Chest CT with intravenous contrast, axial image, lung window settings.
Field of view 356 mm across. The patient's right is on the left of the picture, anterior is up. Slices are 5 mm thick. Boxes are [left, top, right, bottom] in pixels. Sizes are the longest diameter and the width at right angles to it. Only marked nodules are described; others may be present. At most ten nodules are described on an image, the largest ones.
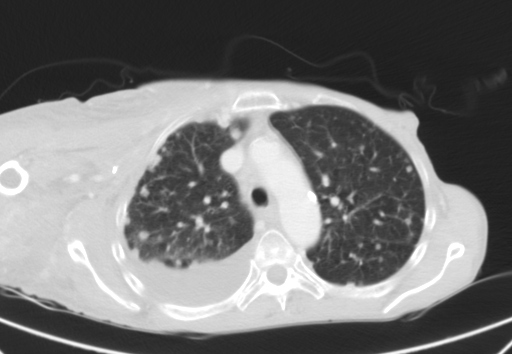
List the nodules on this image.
Numerous pulmonary nodules are seen on this slice. (1) 1.2 x 0.5 cm irregular nodule or cluster of touching nodules in the right upper lung, within [125, 212, 131, 228]. (2) Nodule, 0.8 x 0.4 cm, in the right upper zone, posteriorly, against the costal pleura, within [132, 246, 138, 257]. (3) Nodule, 0.8 x 0.6 cm, in the right upper lung, posteriorly, within [139, 230, 148, 239]. (4) Lesion, 1.1 x 0.6 cm, in the right lung, within [140, 184, 148, 199]. (5) 1.4 x 0.6 cm nodule in the right upper lung, abutting the pleura, within [148, 155, 161, 172]. (6) Nodule, 1.9 x 0.8 cm, in the upper zone of the right lung, posteriorly, abutting the pleura, within [142, 256, 168, 267]. (7) 0.6 x 0.5 cm nodule in the right upper zone, posteriorly, in contact with the chest wall pleura, within [176, 258, 182, 266]. (8) 1.0 x 0.6 cm nodule in the right upper zone, anteriorly, within [217, 120, 230, 129]. (9) Nodule, 1.1 x 0.8 cm, in the right upper lung, anteriorly, within [230, 127, 240, 141]. (10) Nodule, 0.6 x 0.4 cm, in the left upper lung, in contact with the chest wall pleura, within [406, 164, 412, 173].